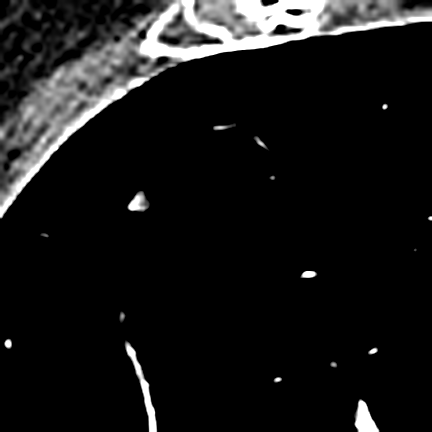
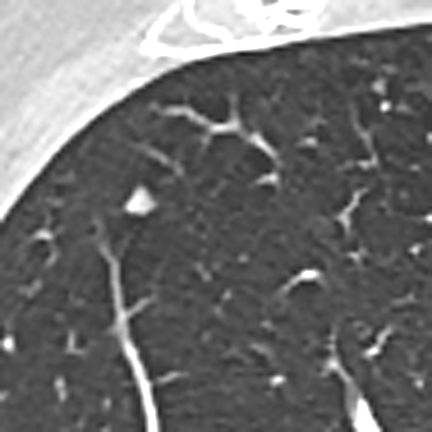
Chest CT, multiplanar views of a nodule.
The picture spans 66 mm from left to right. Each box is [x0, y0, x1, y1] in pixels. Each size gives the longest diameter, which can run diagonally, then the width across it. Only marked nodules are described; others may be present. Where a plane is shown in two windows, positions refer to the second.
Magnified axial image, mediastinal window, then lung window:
This slice shows a nodule of about 5 mm in the lung. Location on the image: [126, 188, 155, 215].
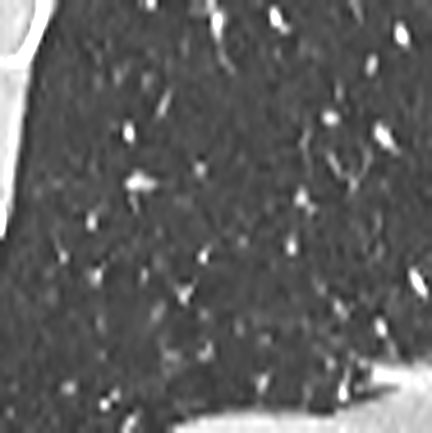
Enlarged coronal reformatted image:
This plane shows a nodule of about 4 mm in the lung. It lies within [132, 175, 154, 195].
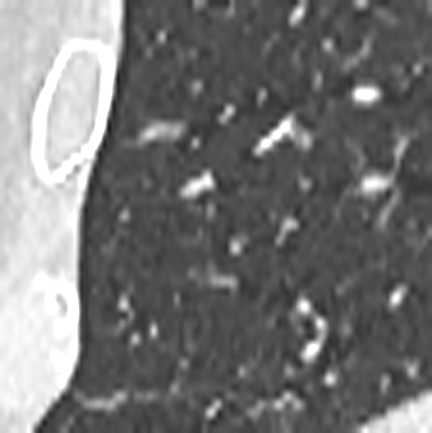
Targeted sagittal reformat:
This plane shows a nodule of about 5 by 3 mm in the lung. Position: [186, 172, 214, 195].
Summary: Nodule in the lung. It has a volume of about 46 mm³ and a craniocaudal extent of 4 mm.